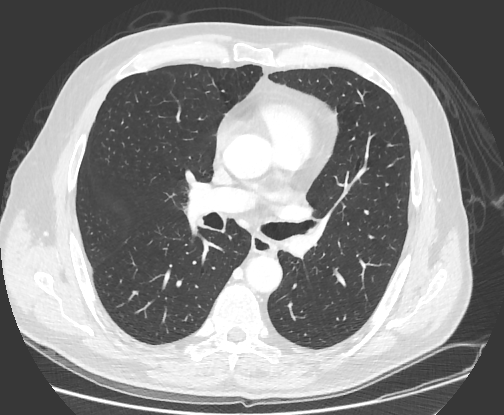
CT of the lungs, six axial slices from top to bottom, lung window settings.
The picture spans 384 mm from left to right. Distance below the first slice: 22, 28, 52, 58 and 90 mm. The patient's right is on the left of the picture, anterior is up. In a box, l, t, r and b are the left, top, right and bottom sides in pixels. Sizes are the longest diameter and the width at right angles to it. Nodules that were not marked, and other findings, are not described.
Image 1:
No marked nodule on this slice.
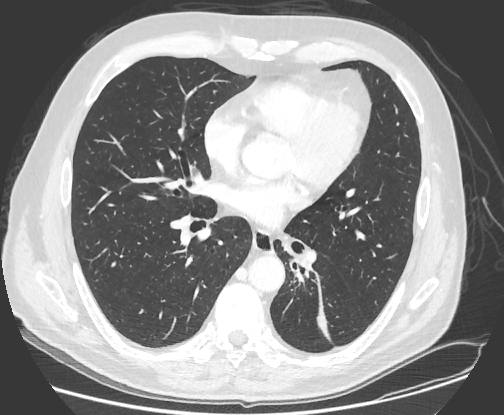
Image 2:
A band-like opacity is seen in the left lower lung, posteriorly; it measures about 42 x 6 mm on this slice. It is larger on the slices below. It lies within l=319, t=283, r=327, b=337.
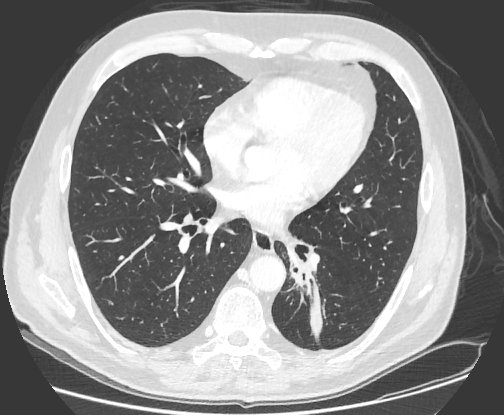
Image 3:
About 38 x 8 mm here. It is larger on the slices below. Position: l=311, t=286, r=321, b=335.
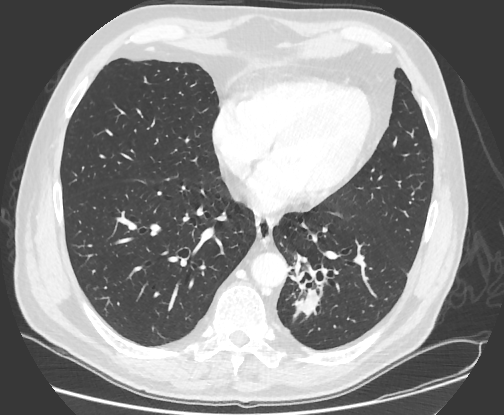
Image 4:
At this level it is about 20 x 15 mm. It is larger on the slices above. It lies within l=297, t=290, r=318, b=314.
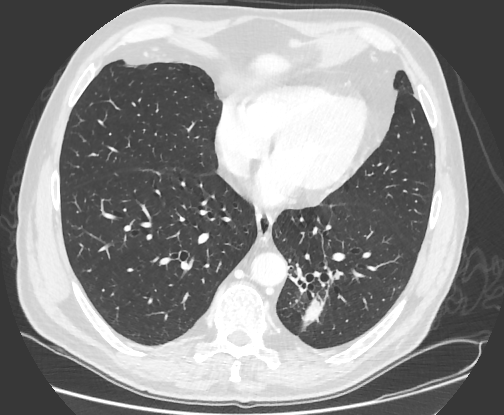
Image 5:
At this level it is about 18 x 9 mm. It is larger on the slices above. Position: l=306, t=300, r=321, b=320.
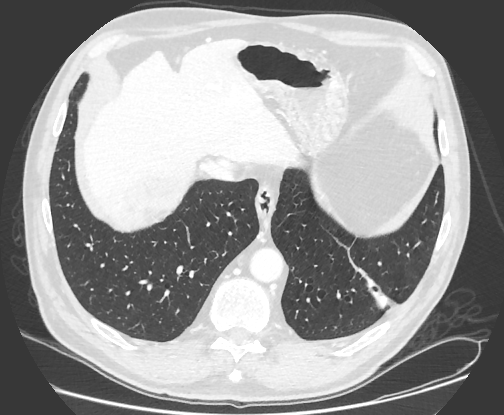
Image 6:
No marked nodule on this slice.
Conclusion: Mass in the lower zone of the left lung, up to 42 mm on these images.